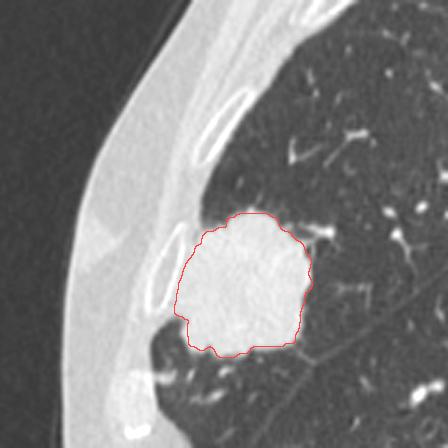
CT of the chest, enlarged sagittal reformat, lung window.
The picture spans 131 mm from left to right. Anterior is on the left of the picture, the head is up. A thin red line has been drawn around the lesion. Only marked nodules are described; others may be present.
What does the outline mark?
There is a solid mass in the lung, measuring about 4.4 x 3.9 cm.
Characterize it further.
It is dense throughout, with no ground-glass part.